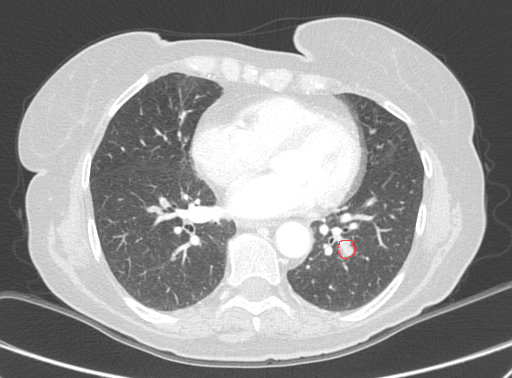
Chest CT, contrast-enhanced, transverse slice, lung window (level -600, width 1600 HU).
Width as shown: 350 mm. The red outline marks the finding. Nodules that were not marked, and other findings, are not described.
There is a solid nodule in the left lung, posterior, measuring about 12 x 11 mm.